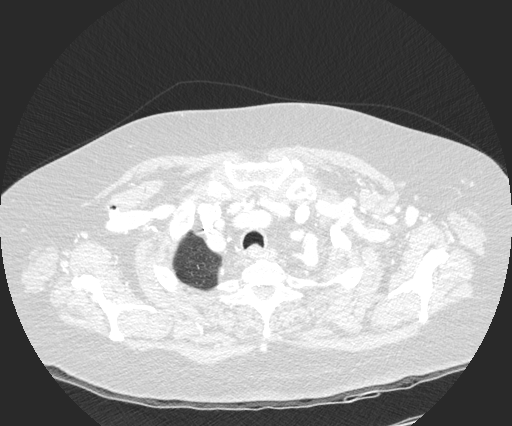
Thoracic CT with intravenous contrast, series of seven axial images, cranial to caudal, lung window (level -550, width 1400 HU).
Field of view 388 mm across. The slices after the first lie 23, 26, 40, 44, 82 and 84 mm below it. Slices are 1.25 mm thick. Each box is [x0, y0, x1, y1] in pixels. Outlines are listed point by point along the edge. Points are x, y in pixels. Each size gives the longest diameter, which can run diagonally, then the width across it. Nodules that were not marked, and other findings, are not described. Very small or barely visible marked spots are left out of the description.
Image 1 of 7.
No marked nodule on this slice.
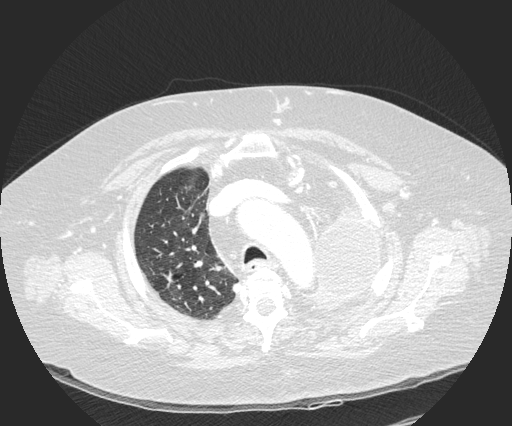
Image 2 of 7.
Solid lung nodule, about 6 by 4 mm. It is larger on the slices below. Position: (202, 214).
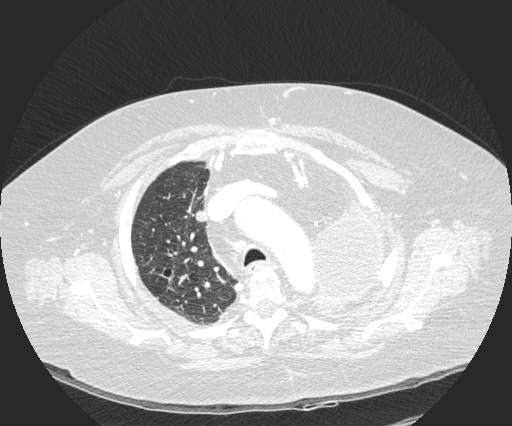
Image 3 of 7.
Rounded solid lung nodule, about 10 by 9 mm. Its bounding box is [196, 210, 206, 221].
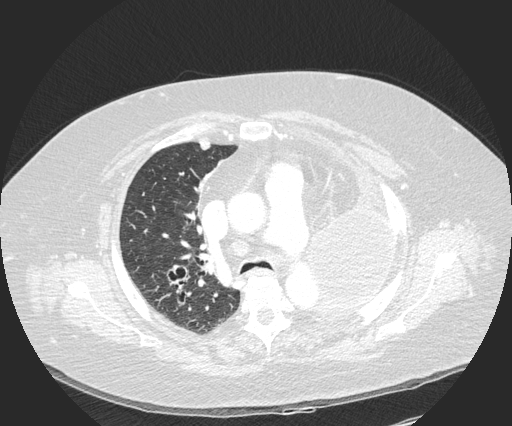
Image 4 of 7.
A solid lung nodule is seen in the lung, anterior, against the costal pleura; it measures about 10 by 6 mm on this slice. It lies within [199, 144, 211, 151].
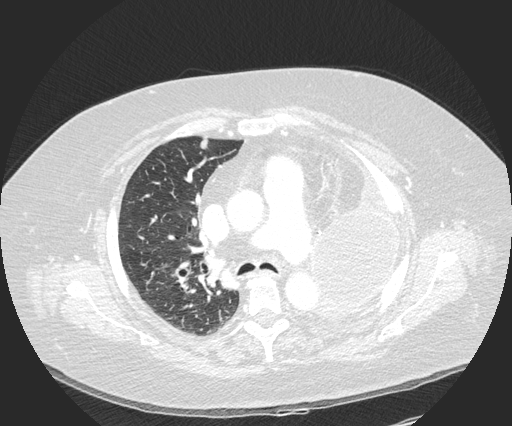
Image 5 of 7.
Solid lung nodule in the lung, anterior, abutting the pleura, about 8 mm. It is dense throughout, with no ground-glass part. Position: [200, 139, 208, 149].
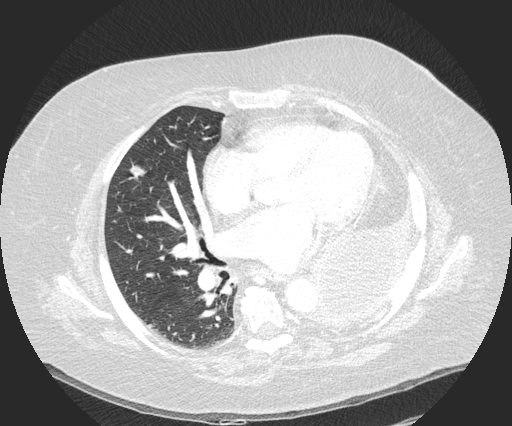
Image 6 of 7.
A solid lung nodule is seen in the right lung, anterior, close to the pleura; it measures about 12 by 8 mm on this slice. Its edge follows 131,170 135,175 143,176 146,173 139,166 135,166.
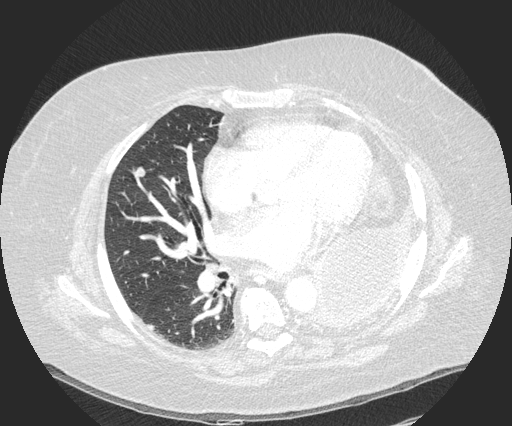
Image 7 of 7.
This slice shows a solid lung nodule of about 9 mm in the right lung, anterior. Position: [136, 167, 146, 177].
Impression: Three nodules are seen on these slices.